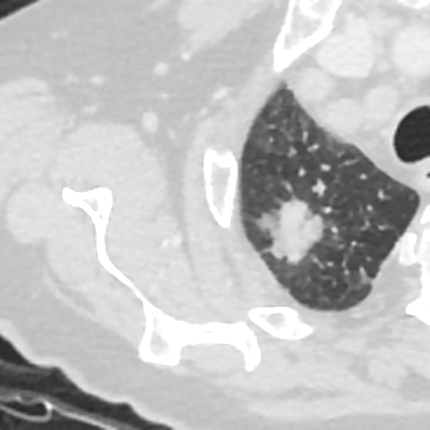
Chest CT, transverse slice, magnified, lung window (level -500, width 1500 HU).
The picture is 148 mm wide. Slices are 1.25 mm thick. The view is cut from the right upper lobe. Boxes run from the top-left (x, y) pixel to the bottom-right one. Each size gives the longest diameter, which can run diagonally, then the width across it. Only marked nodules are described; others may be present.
Description: This slice shows a solid lung nodule of about 2.4 x 2.2 cm in the right upper lobe, close to the pleura. It is dense throughout, with no ground-glass part. Its bounding box is (256, 197) to (323, 262).
Impression: 2.4 cm solid lung nodule in the right upper lobe.